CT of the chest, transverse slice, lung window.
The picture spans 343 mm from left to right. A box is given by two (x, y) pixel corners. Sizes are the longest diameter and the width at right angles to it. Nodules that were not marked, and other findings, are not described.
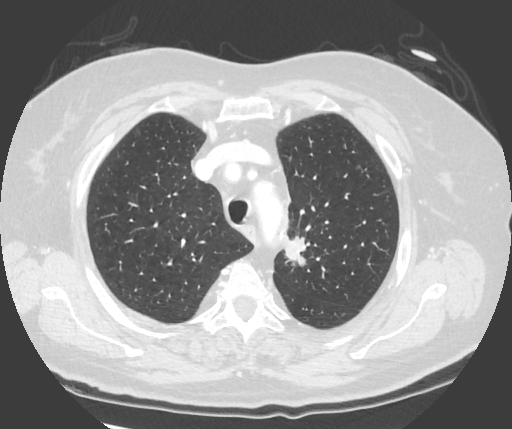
A solid nodule is seen in the left upper lobe; it measures about 1.9 x 1.4 cm on this slice. Its bounding box is (286, 240)-(305, 265).